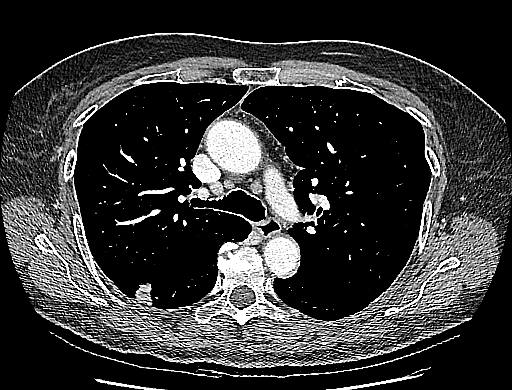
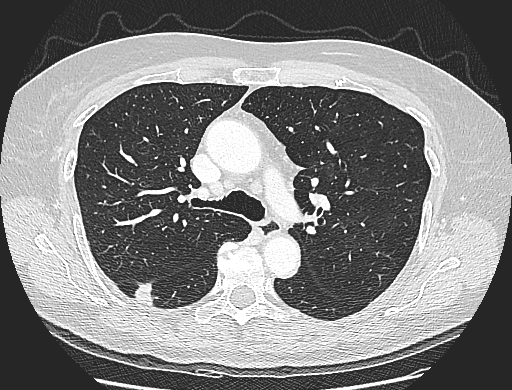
Thoracic CT, axial slice, mediastinal window, then lung window.
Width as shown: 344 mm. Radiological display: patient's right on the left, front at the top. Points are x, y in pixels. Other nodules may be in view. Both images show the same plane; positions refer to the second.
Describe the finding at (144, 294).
Lobulated or irregular solid nodule in the right lung, posteriorly, against the costal pleura, about 18 x 15 mm. It is of uniform soft-tissue density and hides the vessels within it. It is of soft-tissue attenuation, about 120 HU.